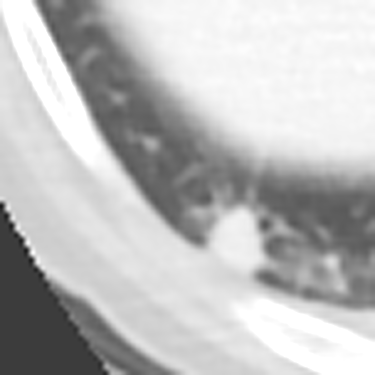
Thoracic CT, magnified transverse slice, lung window settings.
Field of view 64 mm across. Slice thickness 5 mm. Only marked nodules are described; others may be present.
FINDINGS: Solid nodule in the lung, in contact with the chest wall pleura, about 1.2 x 0.9 cm. It is of uniform soft-tissue density and hides the vessels within it.
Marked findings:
1.2 cm solid nodule in the lung.